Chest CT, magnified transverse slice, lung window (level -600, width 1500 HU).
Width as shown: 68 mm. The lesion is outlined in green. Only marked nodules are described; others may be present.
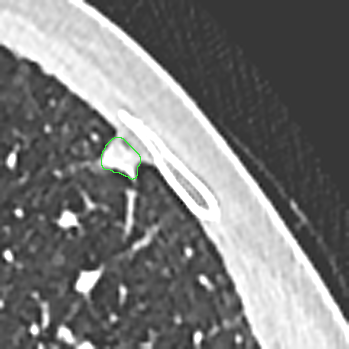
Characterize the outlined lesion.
A solid nodule is seen in the lung, against the costal pleura; it measures about 8 mm on this slice.